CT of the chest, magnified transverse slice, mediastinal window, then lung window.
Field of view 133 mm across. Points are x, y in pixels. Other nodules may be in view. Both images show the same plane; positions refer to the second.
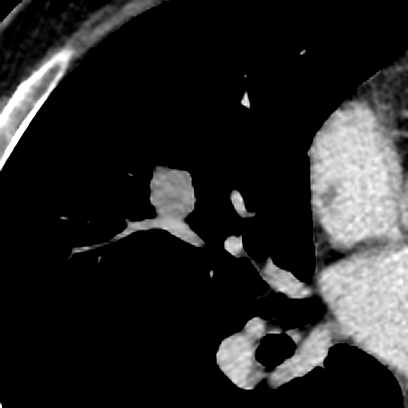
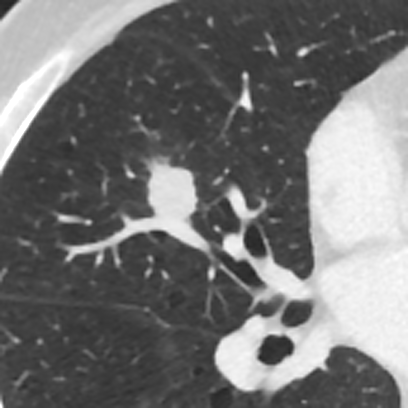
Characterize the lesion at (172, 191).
Solid nodule in the lung, away from the chest wall, about 23 by 19 mm. It is dense throughout, with no ground-glass part. On the soft-tissue window it remains visible, about 40 HU.